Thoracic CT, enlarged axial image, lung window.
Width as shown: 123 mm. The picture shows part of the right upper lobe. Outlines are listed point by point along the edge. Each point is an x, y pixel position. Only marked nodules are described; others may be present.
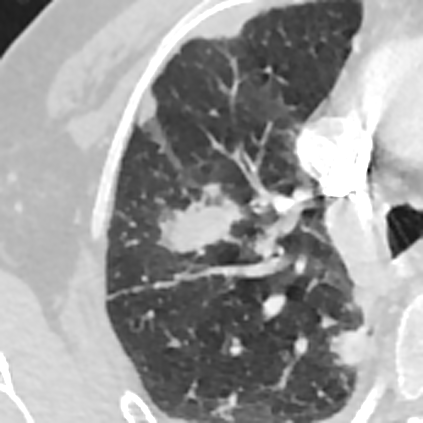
{"findings": "There are three pulmonary nodules on this slice. (1) Lung nodule, 11 by 5 mm, in the right lung, against the costal pleura, outline 152,91 142,108 140,125 152,119 158,110. (2) 26 by 14 mm solid lung nodule in the right upper lobe, outline 243,213 238,203 230,198 213,208 203,199 159,226 159,245 172,253 201,251 223,241 232,227 243,221. (3) Solid lung nodule, 14 by 11 mm, in the right lung, outline 362,325 343,330 330,341 334,362 353,368 361,360 368,343 368,333.", "impression": "Multiple pulmonary nodules, up to 26 mm here."}